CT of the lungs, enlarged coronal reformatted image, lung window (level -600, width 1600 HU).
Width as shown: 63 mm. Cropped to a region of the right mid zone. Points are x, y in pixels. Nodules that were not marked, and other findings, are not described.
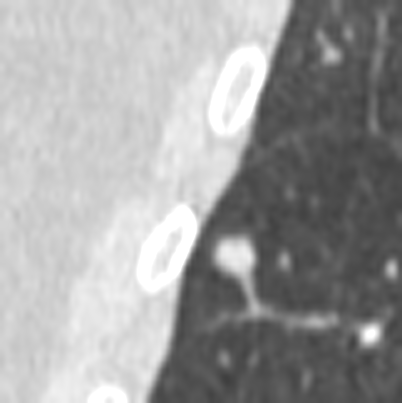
Description: There is a pulmonary nodule in the right mid zone, measuring about 0.6 x 0.5 cm. It lies at (235, 253).